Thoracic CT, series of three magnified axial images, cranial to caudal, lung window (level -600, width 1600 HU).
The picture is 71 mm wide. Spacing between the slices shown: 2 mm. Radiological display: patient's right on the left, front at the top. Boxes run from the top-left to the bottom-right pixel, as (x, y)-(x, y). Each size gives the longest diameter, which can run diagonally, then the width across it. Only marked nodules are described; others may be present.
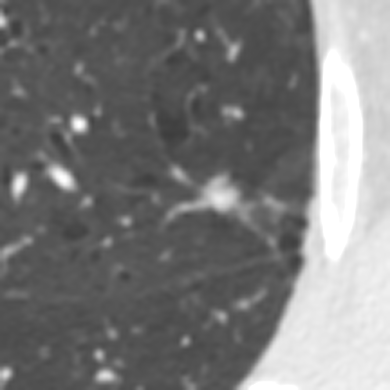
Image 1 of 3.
A solid nodule is seen in the lung; it measures about 5 mm on this slice. This slice passes near its upper edge. Position: (213, 188)-(241, 208).
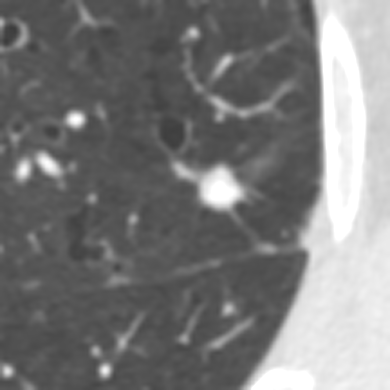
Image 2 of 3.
The nodule measures about 7 mm here. Position: (204, 170)-(241, 207).
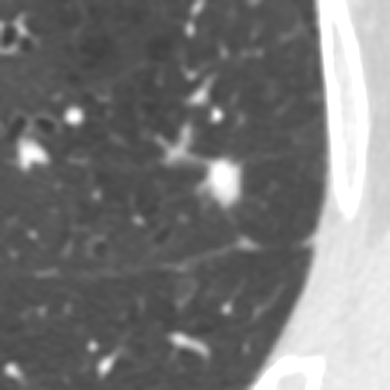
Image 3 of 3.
About 8 x 5 mm here. Location on the image: (213, 159)-(237, 205).
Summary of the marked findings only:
Solid nodule in the lung, up to 8 mm on these images.